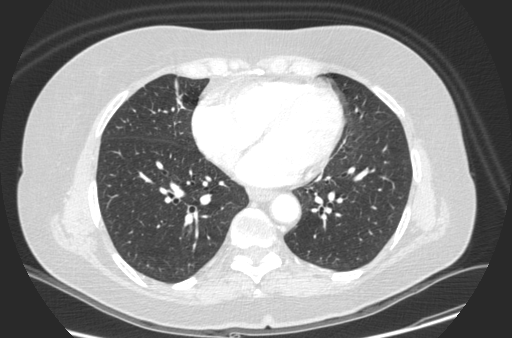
CT of the lungs, series of three axial images, cranial to caudal, lung window settings.
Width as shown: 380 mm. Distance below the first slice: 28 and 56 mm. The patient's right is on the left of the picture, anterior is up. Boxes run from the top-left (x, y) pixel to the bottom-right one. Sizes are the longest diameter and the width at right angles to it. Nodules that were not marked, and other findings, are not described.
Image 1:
No nodule is marked on this slice.
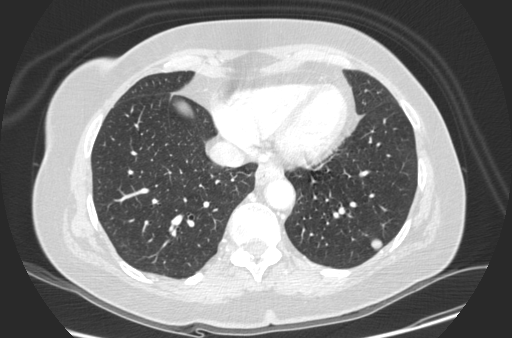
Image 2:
Solid nodule in the left lower zone, posteriorly, about 8 mm. Its bounding box is (371, 240) to (381, 248).
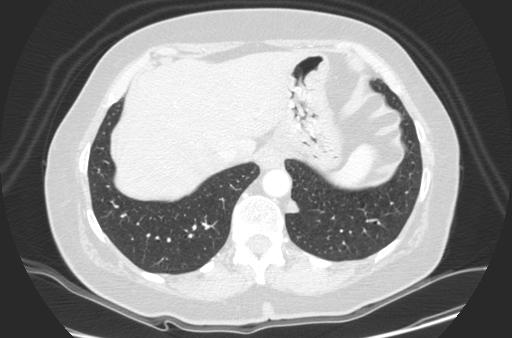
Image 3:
No nodule is marked on this slice.
Conclusion: Solid nodule in the left lower zone, up to 8 mm on these images.